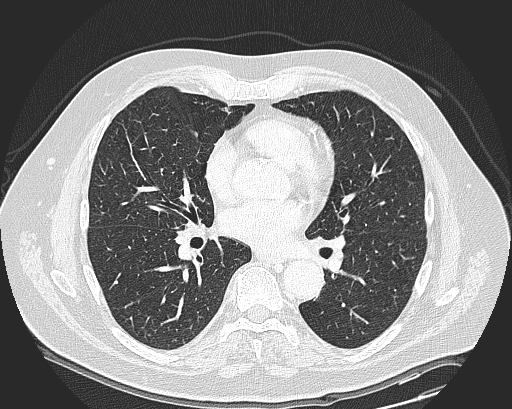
CT of the chest, series of six axial images, cranial to caudal, lung window.
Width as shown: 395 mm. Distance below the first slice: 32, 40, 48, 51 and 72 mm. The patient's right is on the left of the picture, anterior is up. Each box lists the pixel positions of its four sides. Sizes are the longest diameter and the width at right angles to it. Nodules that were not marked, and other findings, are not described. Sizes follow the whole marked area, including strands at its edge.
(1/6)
No nodule is recorded at this level.
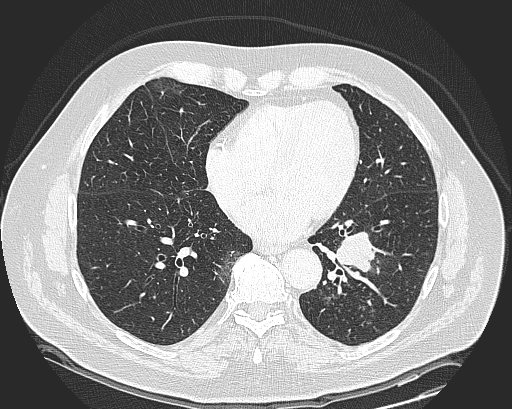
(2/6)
There is a solid mass in the left lung, measuring about 3.0 x 3.0 cm. It is dense throughout, with no ground-glass part. Position: left=337, top=234, right=372, bottom=270.
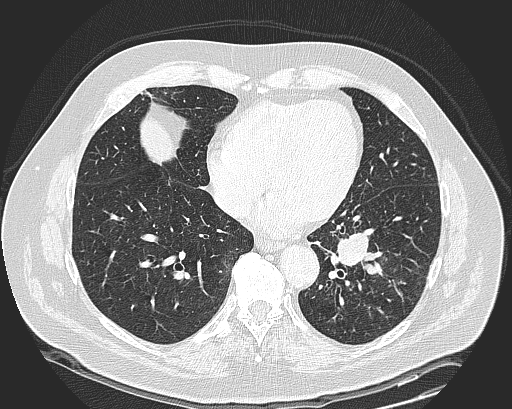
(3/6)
The mass measures about 2.8 x 2.1 cm here. It lies within left=339, top=233, right=367, bottom=264.
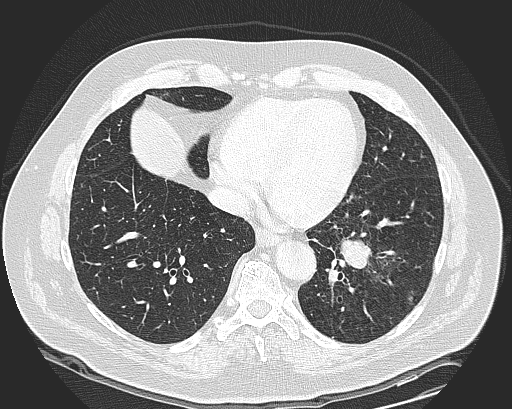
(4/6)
About 2.6 x 2.0 cm here. Location on the image: left=341, top=241, right=369, bottom=268.
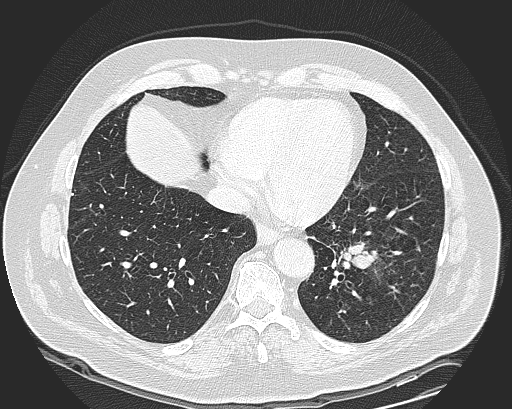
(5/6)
About 2.2 x 1.8 cm here. Location on the image: left=344, top=245, right=371, bottom=268.
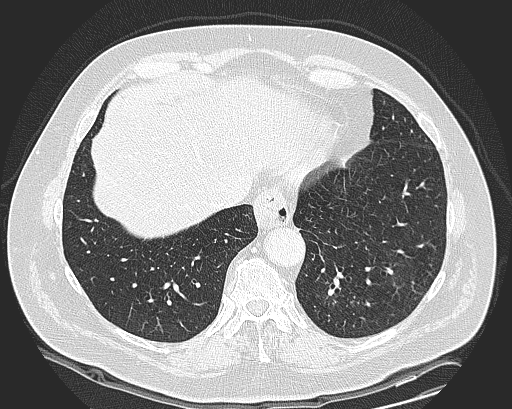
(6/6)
No marked nodule on this slice.
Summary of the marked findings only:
Solid mass in the left lung, up to 3.0 cm on these images.